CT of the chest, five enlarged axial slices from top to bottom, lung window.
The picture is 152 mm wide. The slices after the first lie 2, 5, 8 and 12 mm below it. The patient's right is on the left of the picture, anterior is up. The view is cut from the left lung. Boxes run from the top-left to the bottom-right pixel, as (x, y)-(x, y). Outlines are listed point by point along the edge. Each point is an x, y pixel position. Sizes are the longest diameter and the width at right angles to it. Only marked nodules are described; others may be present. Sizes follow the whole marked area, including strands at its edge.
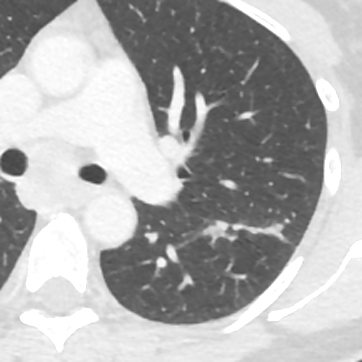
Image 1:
This slice shows two pulmonary nodules. (1) Solid lesion, 1.1 x 0.8 cm, in the left lung, within (204, 222)-(229, 241). (2) Solid lesion, 1.1 x 0.4 cm, in the left lung, within (258, 225)-(283, 234).
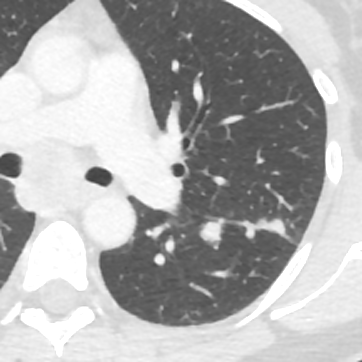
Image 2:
This slice shows at least two nodules. (1) 1.4 x 1.0 cm solid lesion in the left lung, peripheral, within (200, 219)-(224, 249). (2) Irregular nodule or cluster of touching nodules, 1.9 x 1.1 cm, in the left lung, close to the pleura, within (243, 219)-(286, 238).
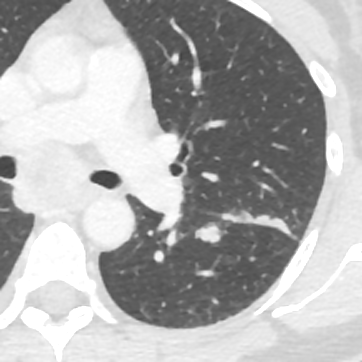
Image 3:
This slice shows at least two lesions. (1) Solid lesion, 1.1 x 0.8 cm, in the left lung, close to the pleura, within (197, 224)-(223, 243). (2) 3.1 x 0.7 cm elongated opacity in the left lung, close to the pleura, outline (221, 216) (235, 223) (260, 224) (291, 234) (284, 222) (267, 215) (253, 217) (243, 211) (239, 217).
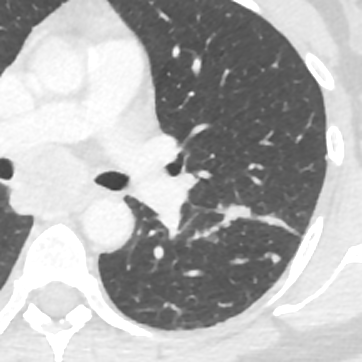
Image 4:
This slice shows at least three nodules. (1) 2.5 x 0.8 cm elongated opacity in the left lung, close to the pleura, outline (249, 207) (230, 207) (224, 212) (222, 222) (217, 227) (208, 229) (199, 237) (207, 236) (229, 226) (238, 218) (250, 216). (2) 1.6 x 0.5 cm elongated, band-like lesion in the left lung, close to the pleura, within (259, 215)-(294, 231). (3) 0.4 x 0.3 cm nodule in the left lung, close to the pleura, within (272, 255)-(281, 263).
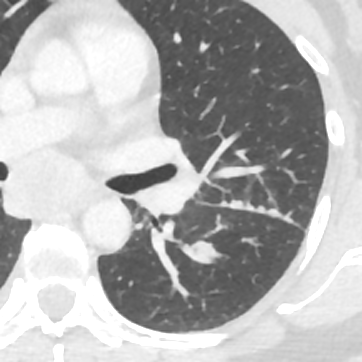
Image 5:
At least two lesions are seen on this slice. (1) 1.1 x 0.7 cm nodule in the left lung, within (197, 244)-(221, 259). (2) Band-like opacity, 3.0 x 0.5 cm, in the left lung, outline (222, 204) (236, 211) (265, 214) (291, 222) (277, 210) (267, 211) (265, 207) (253, 208) (249, 202) (246, 205) (242, 202).
Summary: Multiple pulmonary lesions in the left lung.